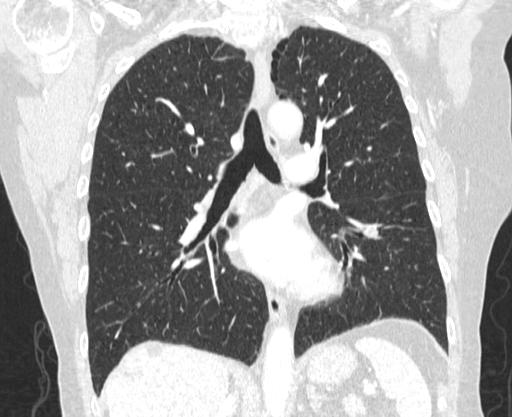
CT of the chest with intravenous contrast, coronal reconstruction, lung window settings.
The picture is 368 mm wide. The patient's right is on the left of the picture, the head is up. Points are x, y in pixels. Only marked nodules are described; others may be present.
{"findings": "Solid nodule in the left lung, about 11 x 9 mm.", "appearance": "It is dense throughout, with no ground-glass part.", "position": "(372, 230)."}